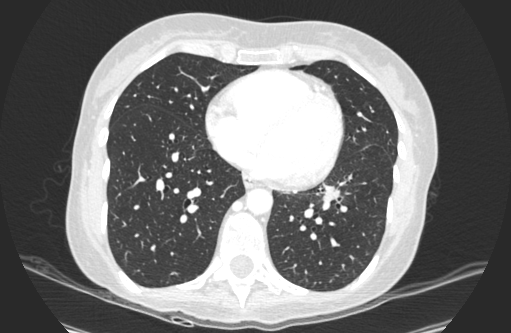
Chest CT, contrast-enhanced, whole-chest slice followed by magnified views.
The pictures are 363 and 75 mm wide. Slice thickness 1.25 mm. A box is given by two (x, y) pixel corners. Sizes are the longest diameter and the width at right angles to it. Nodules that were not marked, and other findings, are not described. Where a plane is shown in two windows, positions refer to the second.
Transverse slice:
Irregular solid nodule in the left lower lobe, about 1.3 x 1.2 cm. It lies within (324, 185)-(338, 202).
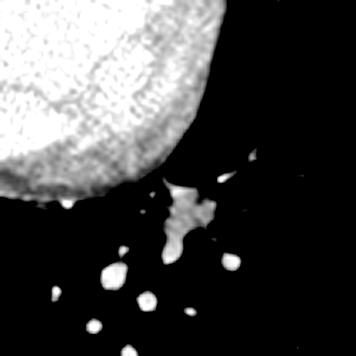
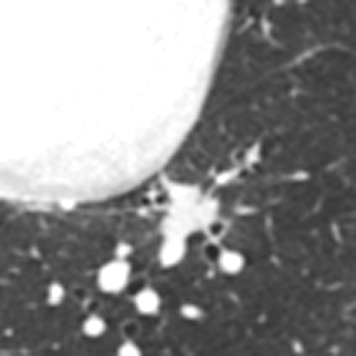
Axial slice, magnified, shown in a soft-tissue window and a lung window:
About 1.3 x 1.2 cm here. It is of soft-tissue attenuation, about 60 HU. It lies within (165, 183)-(214, 241).
IMPRESSION: Solid nodule in the left lower lobe, up to 1.3 cm on these images.